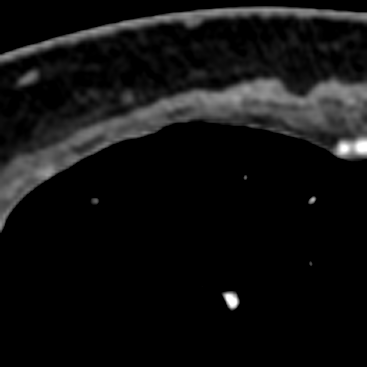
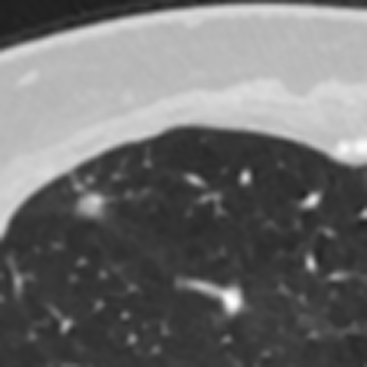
CT of the lungs, magnified axial slice, mediastinal window, then lung window.
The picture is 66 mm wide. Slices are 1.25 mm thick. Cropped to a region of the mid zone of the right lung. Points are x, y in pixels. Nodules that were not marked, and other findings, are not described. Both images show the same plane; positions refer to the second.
FINDINGS: This slice shows a nodule of about 0.5 x 0.4 cm in the mid zone of the right lung, subpleural. It lies about 5 mm from the chest wall pleura. It lies at (93, 207).
Conclusion: Nodule in the right mid zone, 0.4 cm in average diameter.